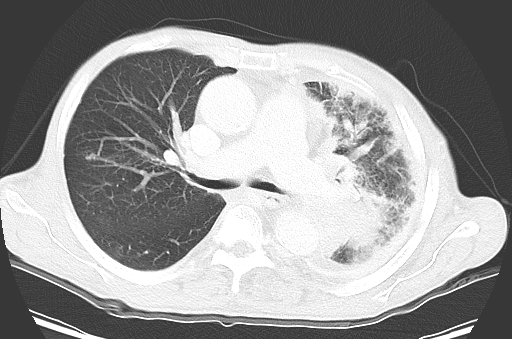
Chest CT, contrast-enhanced, whole-chest slice followed by magnified views.
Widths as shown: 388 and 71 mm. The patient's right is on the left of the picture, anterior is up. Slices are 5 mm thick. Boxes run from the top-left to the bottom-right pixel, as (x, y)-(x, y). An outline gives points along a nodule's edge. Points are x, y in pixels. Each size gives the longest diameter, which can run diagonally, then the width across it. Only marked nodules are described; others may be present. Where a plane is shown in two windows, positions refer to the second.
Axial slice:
A pulmonary nodule is seen in the right lung, surrounded by aerated lung; it measures about 9 x 6 mm on this slice. Position: (86, 153)-(97, 160).
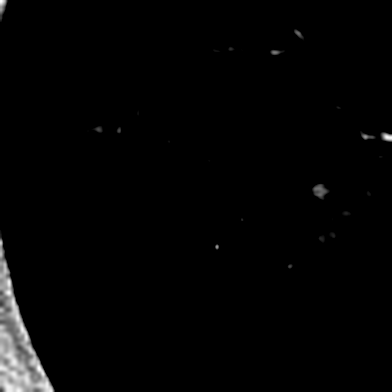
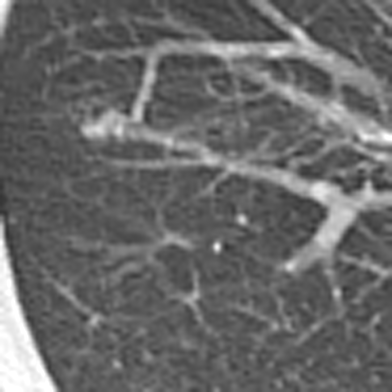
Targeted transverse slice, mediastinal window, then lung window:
A pulmonary nodule is seen in the right lung, away from the chest wall; it measures about 9 x 6 mm on this slice. Outline: (134, 117) (111, 110) (88, 124) (85, 133) (123, 142).
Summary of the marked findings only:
Pulmonary nodule in the right lung, up to 9 mm on these images.